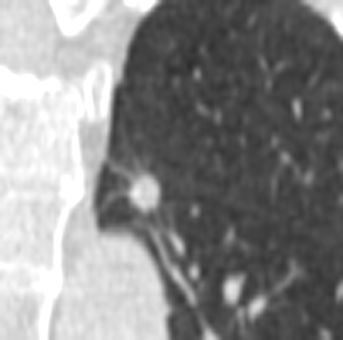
Thoracic CT, coronal reconstruction, magnified, lung window.
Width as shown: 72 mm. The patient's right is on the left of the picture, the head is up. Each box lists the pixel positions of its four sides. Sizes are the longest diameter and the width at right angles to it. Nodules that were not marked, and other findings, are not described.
Description: A solid nodule is seen in the lung; it measures about 0.8 x 0.6 cm on this plane. It is of uniform soft-tissue density and hides the vessels within it. It lies within left=133, top=177, right=161, bottom=210.
IMPRESSION: Solid nodule in the lung, 0.8 cm.